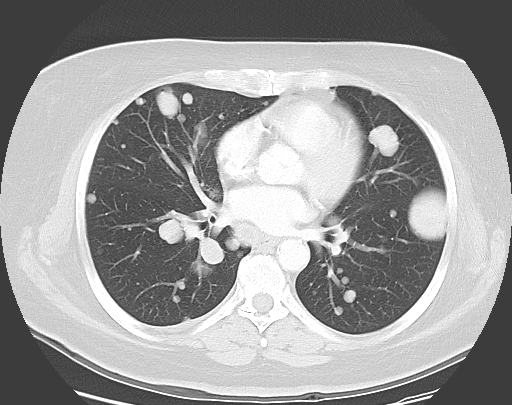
Chest CT, seven axial slices from top to bottom, lung window settings.
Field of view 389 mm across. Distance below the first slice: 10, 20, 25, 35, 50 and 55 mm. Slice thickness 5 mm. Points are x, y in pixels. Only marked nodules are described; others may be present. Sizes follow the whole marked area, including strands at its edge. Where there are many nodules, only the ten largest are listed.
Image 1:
Numerous pulmonary lesions are seen on this slice. (1) 9 mm nodule in the right mid lung, subpleural, at (92, 199). (2) 8 x 6 mm nodule in the right mid zone, anterior, abutting the pleura, at (141, 101). (3) 28 x 17 mm irregular nodule or cluster of touching nodules in the right mid zone, anterior, at (169, 104). (4) Solid nodule, 20 x 20 mm, in the right lung, at (170, 232). (5) Nodule, 10 x 8 mm, in the right mid lung, anterior, close to the pleura, at (187, 98). (6) 31 x 22 mm solid mass in the right lung, at (212, 253). (7) Nodule, 11 x 9 mm, in the mid zone of the right lung, at (232, 244). (8) Nodule, 11 x 8 mm, in the left mid zone, posterior, surrounded by aerated lung, at (351, 295). (9) 26 x 21 mm nodule in the left mid zone, anteriorly, close to the pleura, at (383, 137). (10) 42 x 30 mm solid mass in the left lung, at (427, 215).
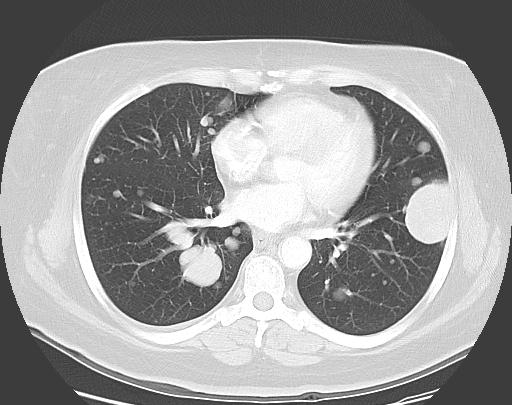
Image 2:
This slice shows many lesions. (1) 8 x 6 mm nodule in the right lung, subpleural, at (100, 159). (2) 8 mm nodule in the right lung, surrounded by aerated lung, at (116, 192). (3) 24 x 18 mm solid nodule in the right lung, at (178, 233). (4) Solid mass, 36 x 32 mm, in the right lung, at (201, 266). (5) Nodule, 10 x 8 mm, in the right lung, anteriorly, at (206, 121). (6) 12 x 10 mm nodule in the right mid lung, at (232, 244). (7) Nodule, 8 x 6 mm, in the right mid lung, at (235, 231). (8) Nodule, 12 x 10 mm, in the left lung, posterior, at (339, 295). (9) Nodule, 11 x 10 mm, in the left mid zone, anteriorly, close to the pleura, at (425, 147). (10) 48 x 40 mm solid mass in the left lung, against the costal pleura, at (430, 212).
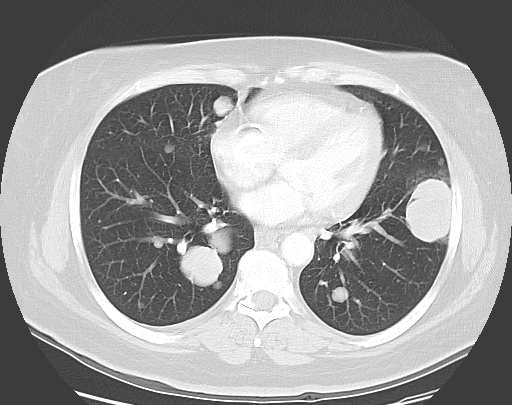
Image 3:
This slice shows six pulmonary lesions. (1) 9 x 7 mm nodule in the right lung, surrounded by aerated lung, at (158, 242). (2) 7 mm nodule in the lower zone of the right lung, anterior, at (168, 149). (3) Solid mass, 52 x 40 mm, in the right lung, at (201, 265). (4) 19 x 15 mm nodule in the right lung, anterior, at (223, 106). (5) 16 x 14 mm nodule in the left lung, posterior, surrounded by aerated lung, at (339, 295). (6) Solid mass, 50 x 38 mm, in the left lung, abutting the pleura, at (430, 209).
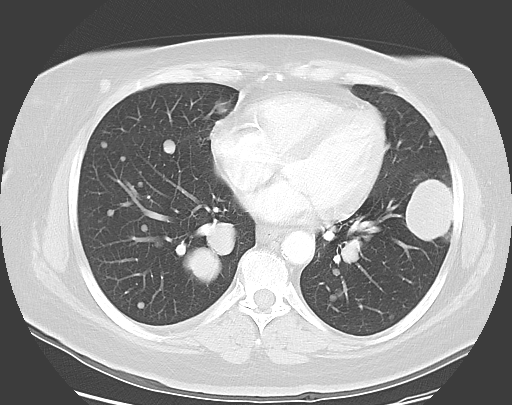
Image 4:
Numerous pulmonary lesions are seen on this slice. (1) Nodule, 7 x 5 mm, in the lower zone of the right lung, anteriorly, at (104, 143). (2) Nodule, 6 mm, in the lower zone of the right lung, surrounded by aerated lung, at (123, 159). (3) 6 mm nodule in the right lower lung, posterior, close to the pleura, at (141, 305). (4) 13 x 10 mm nodule in the lower zone of the right lung, anterior, surrounded by aerated lung, at (170, 146). (5) Solid mass, 52 x 32 mm, in the right lung, at (205, 266). (6) 13 x 10 mm nodule in the right lung, anterior, at (220, 106). (7) 7 x 5 mm nodule in the left lung, posterior, at (333, 298). (8) Nodule, 7 mm, in the left lung, posterior, away from the chest wall, at (336, 272). (9) 17 x 16 mm nodule in the left lower zone, at (351, 252). (10) Solid mass, 47 x 36 mm, in the left lung, against the costal pleura, at (429, 212).
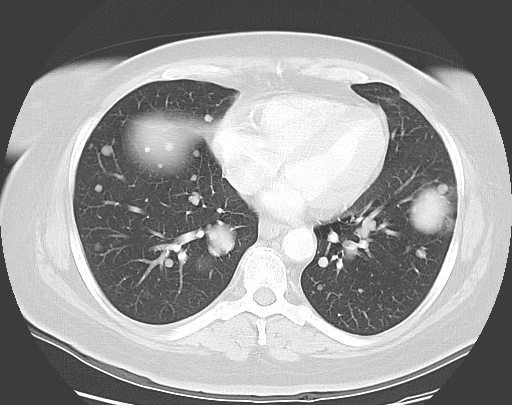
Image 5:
This slice shows many lesions. (1) 7 mm nodule in the right lower lung, away from the chest wall, at (98, 188). (2) Nodule, 10 x 8 mm, in the right lower zone, anterior, at (107, 151). (3) 7 mm nodule in the lower zone of the right lung, posterior, away from the chest wall, at (169, 263). (4) Nodule, 7 mm, in the right lower zone, anteriorly, at (169, 147). (5) Nodule, 10 x 7 mm, in the right lower zone, surrounded by aerated lung, at (194, 199). (6) Solid nodule, 28 x 25 mm, in the right lung, at (220, 236). (7) 10 x 8 mm nodule in the left lower lung, at (322, 263). (8) 36 x 17 mm irregular mass or group of merging nodules in the left lower zone, surrounded by aerated lung, at (365, 231). (9) Nodule, 9 mm, in the left lower lung, at (420, 254). (10) Solid mass, 44 x 38 mm, in the left lung, at (431, 210).
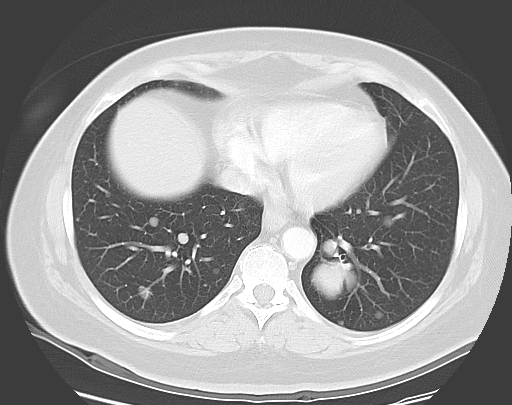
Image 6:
There are ten pulmonary lesions on this slice. (1) Nodule, 3 mm, in the lower zone of the right lung, peripheral, at (78, 219). (2) Nodule, 11 x 10 mm, in the right lower lung, posterior, at (145, 293). (3) 8 mm nodule in the lower zone of the right lung, away from the chest wall, at (154, 222). (4) 10 x 9 mm nodule in the right lower zone, away from the chest wall, at (183, 238). (5) Nodule, 6 mm, in the right lower lung, posterior, at (216, 270). (6) 36 x 28 mm solid mass in the left lower lobe, posteriorly, at (330, 279). (7) Nodule, 5 mm, in the lower zone of the left lung, posterior, at (341, 323). (8) Nodule, 4 mm, in the left lower zone, surrounded by aerated lung, at (358, 210). (9) Nodule, 7 x 5 mm, in the left lower zone, posterior, at (378, 315). (10) Nodule, 10 x 8 mm, in the lower zone of the left lung, at (388, 221).
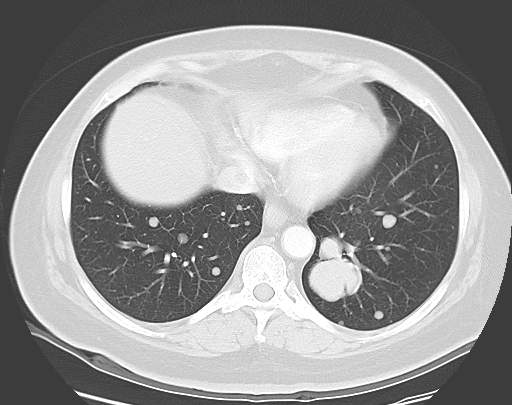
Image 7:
There are 12 pulmonary lesions on this slice. (1) Nodule, 10 x 8 mm, in the right lower lung, surrounded by aerated lung, at (153, 222). (2) Nodule, 9 mm, in the right lower zone, away from the chest wall, at (183, 239). (3) Nodule, 8 mm, in the lower zone of the right lung, posterior, at (216, 271). (4) Nodule, 4 mm, in the lower zone of the right lung, away from the chest wall, at (223, 214). (5) Nodule, 5 mm, in the right lower zone, away from the chest wall, at (239, 207). (6) 5 mm nodule in the lower zone of the right lung, surrounded by aerated lung, at (247, 223). (7) Solid mass, 50 x 41 mm, in the left lower lobe, posteriorly, at (334, 280). (8) 5 mm nodule in the left lower lung, posterior, at (342, 323). (9) 7 mm nodule in the left lower zone, posterior, at (378, 314). (10) 12 x 11 mm nodule in the left lower zone, surrounded by aerated lung, at (389, 222).
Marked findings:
These slices show multiple lesions in both lungs.